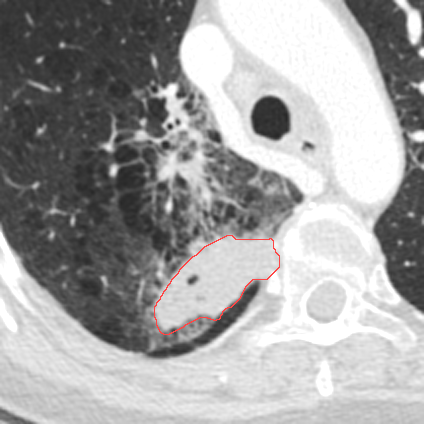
CT of the chest, enlarged axial slice, lung window.
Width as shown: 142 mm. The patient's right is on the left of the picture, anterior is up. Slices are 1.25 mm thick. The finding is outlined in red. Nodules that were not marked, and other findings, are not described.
Solid mass in the lung, about 48 x 21 mm.